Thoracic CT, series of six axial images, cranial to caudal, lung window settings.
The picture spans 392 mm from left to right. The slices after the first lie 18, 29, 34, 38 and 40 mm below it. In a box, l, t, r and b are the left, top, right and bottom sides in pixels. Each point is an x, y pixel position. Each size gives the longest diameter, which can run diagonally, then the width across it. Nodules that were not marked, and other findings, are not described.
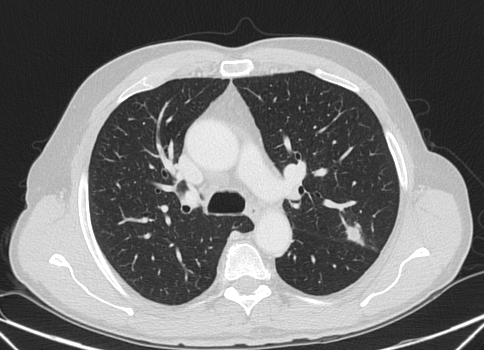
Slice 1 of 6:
There is a solid nodule in the left lung, posteriorly, measuring about 22 x 16 mm. Its bounding box is l=347, t=224, r=365, b=246.
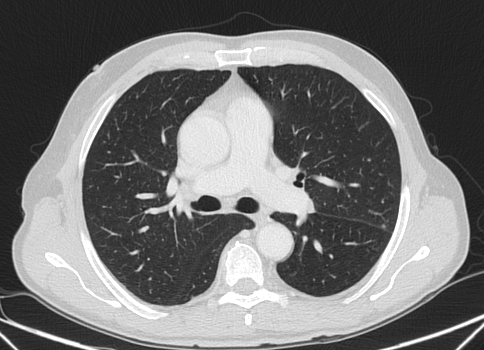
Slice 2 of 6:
This slice shows a nodule of about 4 mm in the left mid zone, close to the pleura. Location on the image: (383, 226).
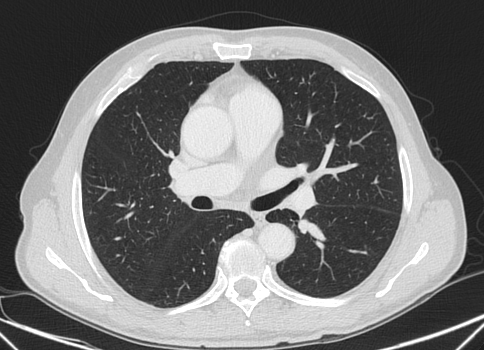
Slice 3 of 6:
There is a nodule in the left mid zone, posteriorly, measuring about 4 mm. It lies at (365, 247).
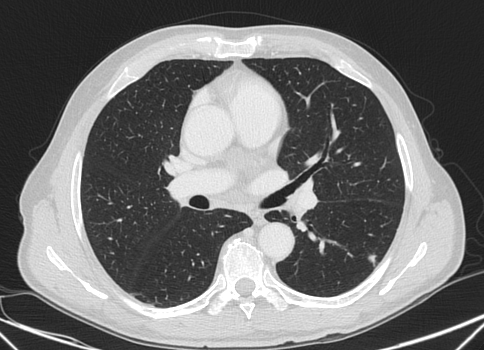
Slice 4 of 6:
There is a solid nodule in the left mid lung, posteriorly, measuring about 10 x 6 mm. Position: l=369, t=255, r=377, b=266.
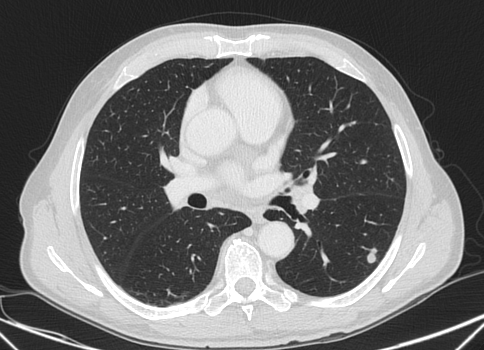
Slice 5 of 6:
This slice shows a solid nodule of about 14 x 8 mm in the left mid lung, posteriorly, close to the pleura. It lies about 3 mm from the chest wall pleura. Location on the image: l=368, t=248, r=377, b=264.
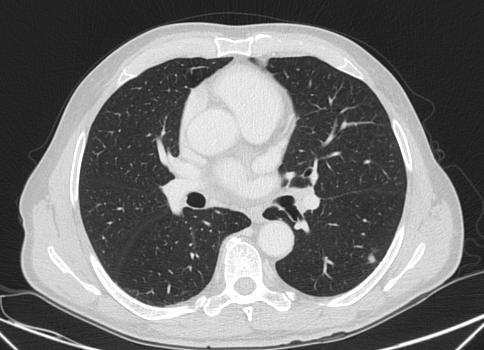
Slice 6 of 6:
There is a solid nodule in the mid zone of the left lung, posterior, measuring about 9 x 7 mm. It lies within l=368, t=253, r=376, b=263.
Impression: These slices show multiple nodules in the left lung.